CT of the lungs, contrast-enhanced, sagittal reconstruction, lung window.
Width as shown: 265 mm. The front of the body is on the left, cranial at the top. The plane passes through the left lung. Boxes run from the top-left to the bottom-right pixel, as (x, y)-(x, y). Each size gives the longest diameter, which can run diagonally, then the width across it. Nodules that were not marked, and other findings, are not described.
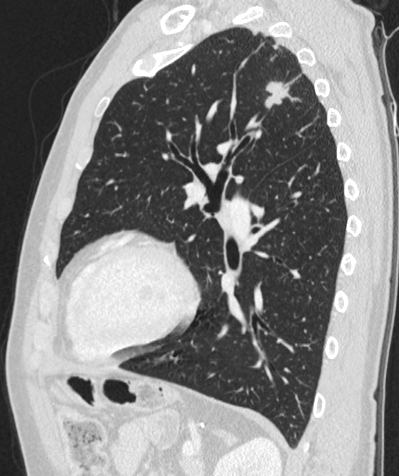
FINDINGS: This plane shows a solid nodule of about 20 x 15 mm in the upper zone of the left lung, posteriorly. Its bounding box is (265, 83)-(289, 107).